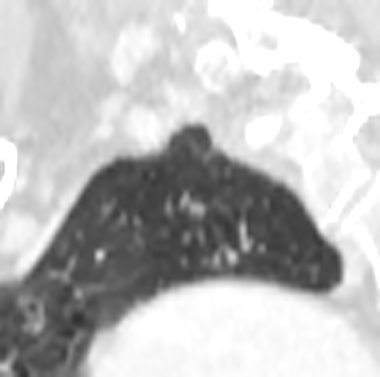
CT of the lungs, targeted sagittal reformatted image, lung window (level -500, width 1500 HU).
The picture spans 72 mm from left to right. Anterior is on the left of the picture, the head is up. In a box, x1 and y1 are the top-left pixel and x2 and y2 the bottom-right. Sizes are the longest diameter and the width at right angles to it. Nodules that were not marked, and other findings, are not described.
- Findings: This plane shows a nodule of about 3 mm in the lung.
- Position: x1=189 y1=205 x2=202 y2=217.